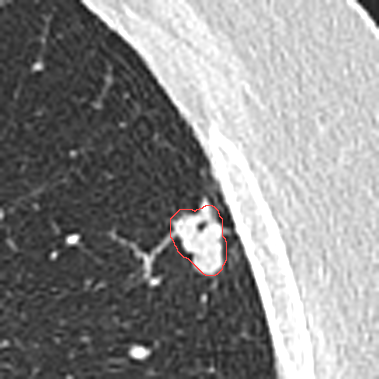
CT of the lungs, axial image, magnified, lung window (level -550, width 1400 HU).
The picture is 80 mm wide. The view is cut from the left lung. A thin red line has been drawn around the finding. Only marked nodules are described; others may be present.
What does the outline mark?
A solid nodule is seen in the left lung; it measures about 15 x 11 mm on this slice.